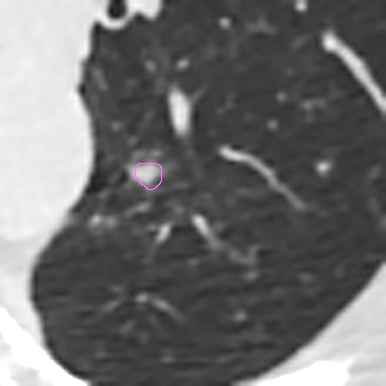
CT of the chest, targeted transverse slice, lung window.
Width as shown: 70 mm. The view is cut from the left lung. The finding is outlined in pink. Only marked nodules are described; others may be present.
{"findings": "A pulmonary nodule is seen in the left lung; it measures about 5 mm on this slice.", "impression": "Pulmonary nodule in the left lung, mean diameter 5 mm."}